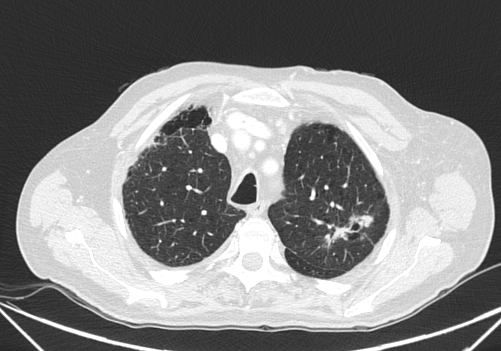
CT of the chest, an overview slice, then enlarged views.
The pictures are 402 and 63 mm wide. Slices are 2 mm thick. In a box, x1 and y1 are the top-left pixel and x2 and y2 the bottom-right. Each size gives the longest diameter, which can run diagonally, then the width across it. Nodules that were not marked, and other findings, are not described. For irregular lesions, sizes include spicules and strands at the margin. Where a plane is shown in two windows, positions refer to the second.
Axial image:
There are two pulmonary nodules on this slice. (1) 16 x 9 mm solid nodule in the left upper lung, surrounded by aerated lung, within x1=333 y1=227 x2=349 y2=239. (2) Nodule, 10 x 10 mm, in the left upper lobe, within x1=361 y1=216 x2=373 y2=227.
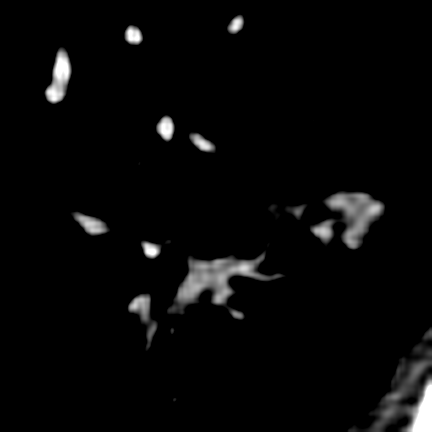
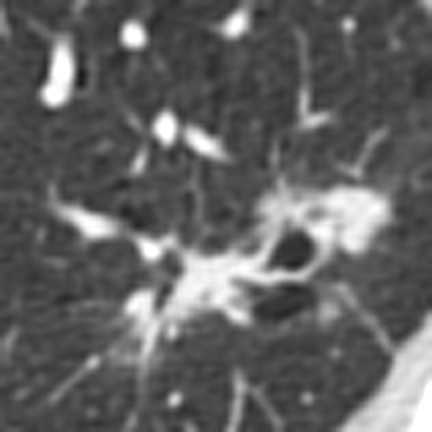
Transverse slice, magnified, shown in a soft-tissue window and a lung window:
There are two pulmonary nodules on this slice. (1) 16 x 9 mm solid nodule in the upper zone of the left lung, away from the chest wall, within x1=170 y1=252 x2=261 y2=322. (2) Nodule, 10 x 9 mm, in the left lung, within x1=325 y1=191 x2=391 y2=256.
Impression: These slices show two nodules in the left lung.